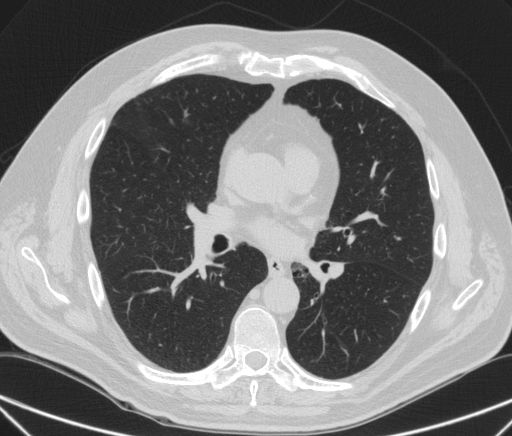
CT of the chest, four axial slices from top to bottom, lung window (level -450, width 1500 HU).
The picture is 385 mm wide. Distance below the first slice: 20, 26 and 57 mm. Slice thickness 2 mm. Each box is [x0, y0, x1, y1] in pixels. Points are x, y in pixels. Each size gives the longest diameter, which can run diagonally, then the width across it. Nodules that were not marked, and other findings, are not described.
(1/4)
No nodule is marked on this slice.
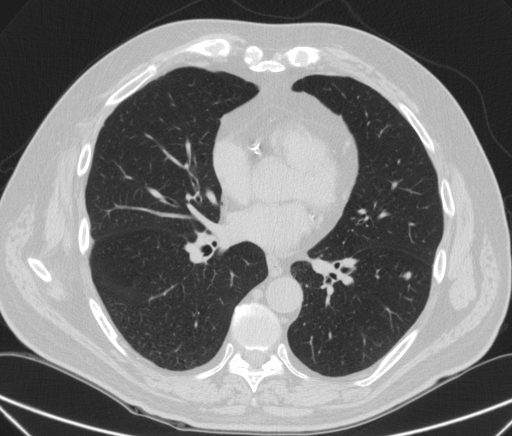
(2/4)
A solid nodule is seen in the left lung; it measures about 6 mm on this slice. It is larger on the slices below. Its bounding box is [404, 272, 411, 280].
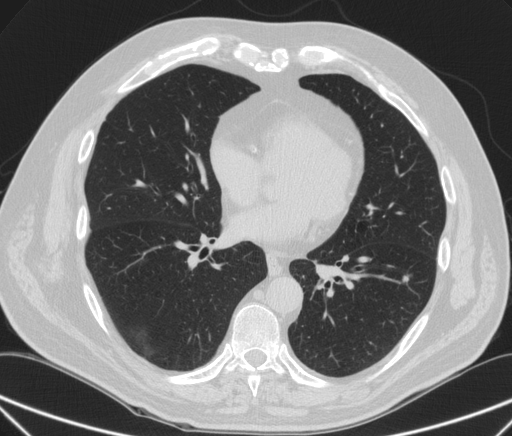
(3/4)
The nodule measures about 5 mm here. It is larger on the slices above. Position: (406, 279).
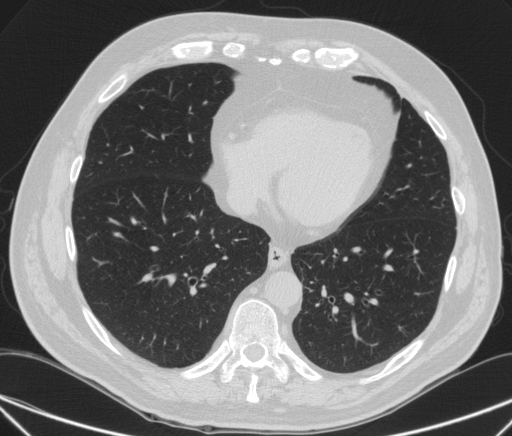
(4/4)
No nodule is marked on this slice.
IMPRESSION: Nodule in the left lung, up to 6 mm on these images.